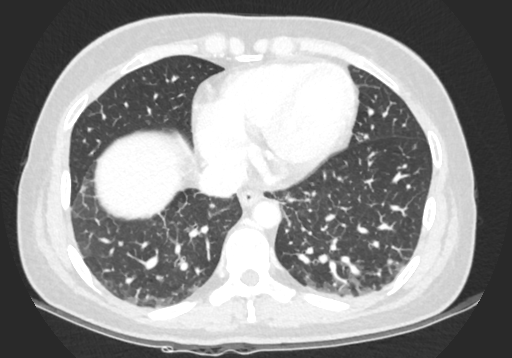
CT of the chest, contrast-enhanced, axial image, lung window.
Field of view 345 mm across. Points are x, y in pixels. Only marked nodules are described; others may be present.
Findings: This slice shows six pulmonary nodules. (1) Nodule, 0.4 x 0.2 cm, in the right lower lung, posterior, at (121, 285). (2) 0.5 x 0.5 cm nodule in the right lower zone, posteriorly, at (161, 279). (3) 0.4 x 0.3 cm nodule in the lower zone of the right lung, at (212, 206). (4) Nodule, 0.4 x 0.3 cm, in the left lower zone, surrounded by aerated lung, at (366, 136). (5) 0.4 x 0.3 cm nodule in the left lower zone, posteriorly, close to the pleura, at (380, 270). (6) 0.5 x 0.5 cm nodule in the left lower zone, posterior, subpleural, at (390, 262).
Summary: Six pulmonary nodules in both lungs, the largest 0.5 cm on this slice.